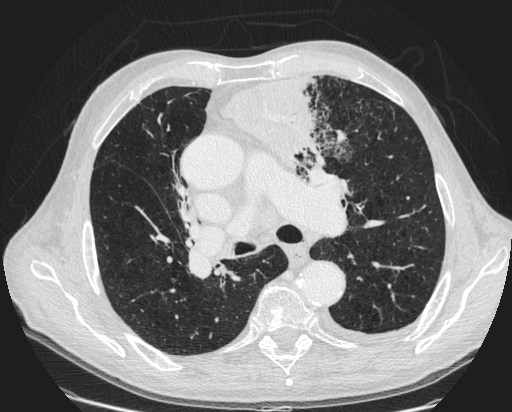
Thoracic CT with intravenous contrast, whole-chest slice followed by magnified views.
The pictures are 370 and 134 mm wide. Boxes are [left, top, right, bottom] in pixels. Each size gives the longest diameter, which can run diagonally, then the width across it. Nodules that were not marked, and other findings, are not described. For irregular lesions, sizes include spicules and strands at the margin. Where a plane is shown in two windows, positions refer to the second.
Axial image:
An irregularly shaped solid lung mass is seen in the lung, anterior; it measures about 77 x 70 mm on this slice. Position: [221, 74, 318, 172].
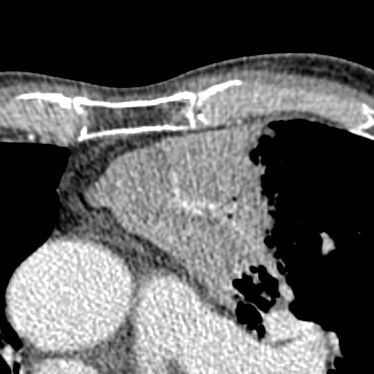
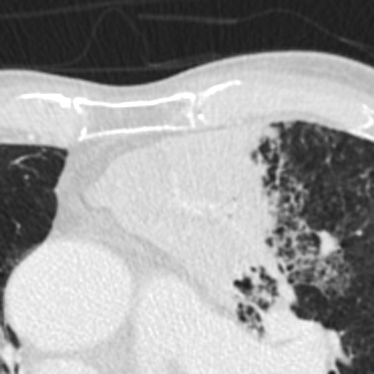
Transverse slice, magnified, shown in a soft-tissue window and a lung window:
This slice shows a solid lung mass of about 77 x 70 mm. It is of soft-tissue attenuation, about 70 HU. Its bounding box is [86, 119, 282, 317].
Impression: Solid lung mass, up to 77 mm on these images.